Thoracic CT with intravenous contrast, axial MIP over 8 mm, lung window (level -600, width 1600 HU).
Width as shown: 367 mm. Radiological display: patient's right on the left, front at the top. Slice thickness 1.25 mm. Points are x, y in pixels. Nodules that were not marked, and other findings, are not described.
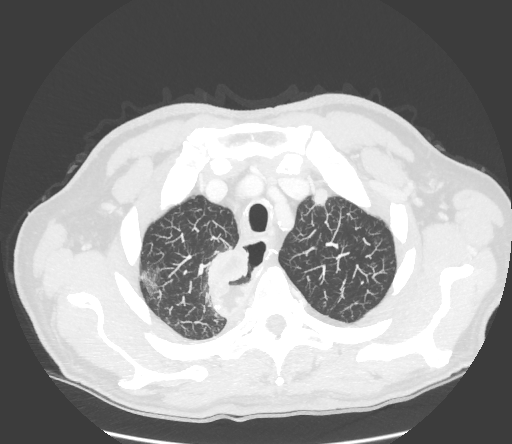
{"findings": "A solid pulmonary nodule is seen in the left upper zone, anterior; it measures about 15 x 14 mm on this projection.", "position": "(321, 197).", "impression": "15 mm solid pulmonary nodule in the left upper zone."}